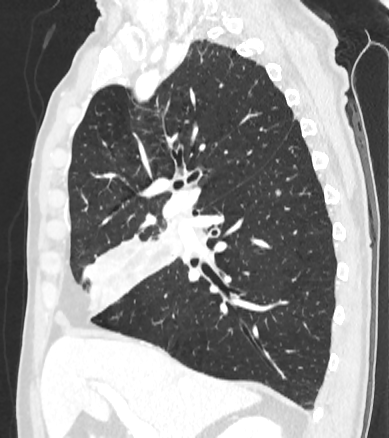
CT of the chest, sagittal reconstruction, lung window settings.
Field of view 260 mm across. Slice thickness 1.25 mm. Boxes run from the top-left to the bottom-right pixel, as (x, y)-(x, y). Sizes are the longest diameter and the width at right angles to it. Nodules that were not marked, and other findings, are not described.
- Findings: Solid lesion in the lung, anterior, about 79 by 43 mm.
- Appearance: It is dense throughout, with no ground-glass part.
- Position: (84, 228)-(183, 315).
- Impression: 79 mm solid lesion in the lung.